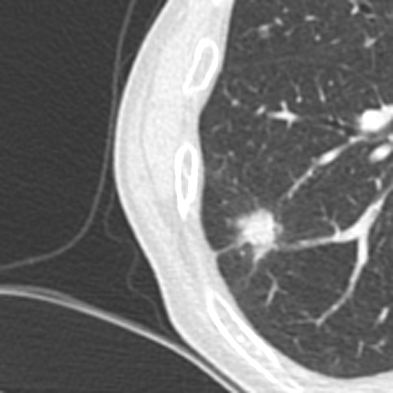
Thoracic CT, enlarged transverse slice, lung window settings.
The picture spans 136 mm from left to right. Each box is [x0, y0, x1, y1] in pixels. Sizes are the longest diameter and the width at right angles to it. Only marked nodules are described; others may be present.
{"findings": "There is a solid nodule in the lung, measuring about 2.0 x 1.6 cm.", "position": "It lies within [238, 208, 283, 263]."}